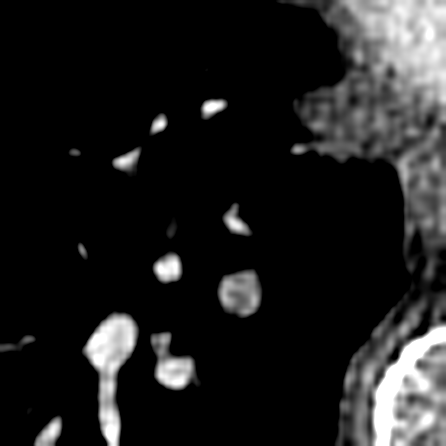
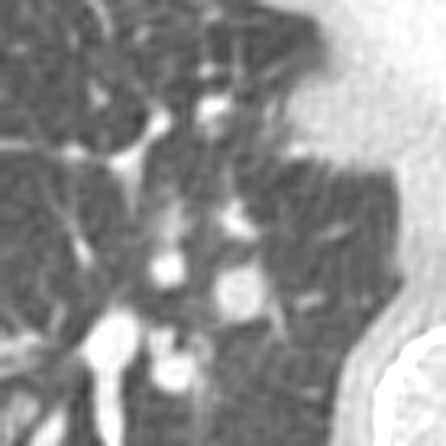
Thoracic CT, one lung nodule in several planes.
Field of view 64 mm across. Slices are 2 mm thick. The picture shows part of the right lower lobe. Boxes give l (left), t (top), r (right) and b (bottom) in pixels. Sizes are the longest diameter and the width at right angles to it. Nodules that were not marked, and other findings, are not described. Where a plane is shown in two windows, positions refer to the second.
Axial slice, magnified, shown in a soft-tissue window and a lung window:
A round solid lung nodule is seen in the right lower lobe, surrounded by aerated lung; it measures about 9 mm on this slice. It is of uniform soft-tissue density and hides the vessels within it. Position: l=213, t=261, r=270, b=322.
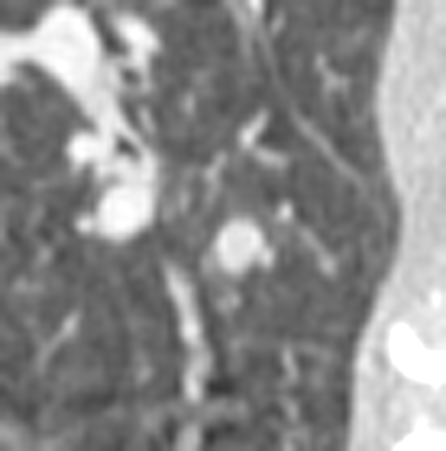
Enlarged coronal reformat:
This plane shows a solid lung nodule of about 9 by 7 mm in the right lower lobe. It lies within l=218, t=215, r=270, b=270.
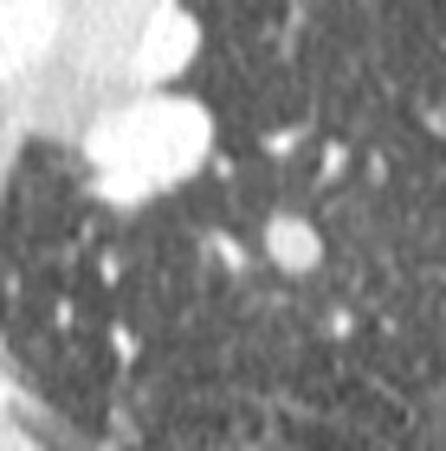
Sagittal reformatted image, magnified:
Solid lung nodule in the right lower lobe, about 10 by 8 mm. Location on the image: l=267, t=215, r=324, b=270.
IMPRESSION: Solid lung nodule in the right lower lobe. It measures 9 mm on its widest slice and 8 mm from top to bottom, volume about 310 mm³.